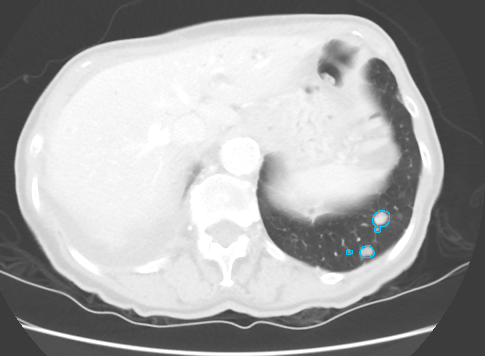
Chest CT, contrast-enhanced, axial image, lung window.
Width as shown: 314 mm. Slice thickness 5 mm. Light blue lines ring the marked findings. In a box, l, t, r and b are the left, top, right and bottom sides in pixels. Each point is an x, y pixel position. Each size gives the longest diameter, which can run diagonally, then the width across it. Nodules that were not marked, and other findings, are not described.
- Findings: This slice shows three pulmonary nodules. (1) 3 mm nodule in the left basal lung, posteriorly, close to the pleura, at (348, 252). (2) 9 by 7 mm nodule in the left basal zone, posterior, peripheral, within l=360, t=246, r=373, b=256. (3) 14 by 10 mm nodule in the left basal lung, posterior, within l=373, t=211, r=388, b=231.